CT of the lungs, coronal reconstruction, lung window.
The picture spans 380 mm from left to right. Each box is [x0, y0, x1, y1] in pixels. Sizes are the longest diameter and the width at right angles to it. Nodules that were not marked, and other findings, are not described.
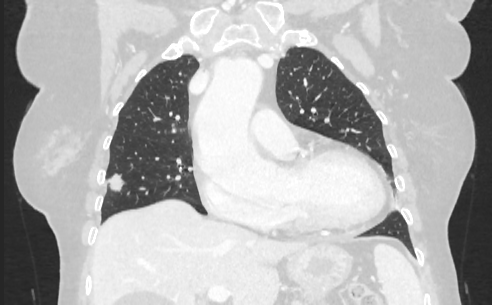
- Findings: A solid nodule is seen in the right lung; it measures about 14 by 12 mm on this plane.
- Appearance: It is of uniform soft-tissue density and hides the vessels within it.
- Position: [108, 174, 123, 190].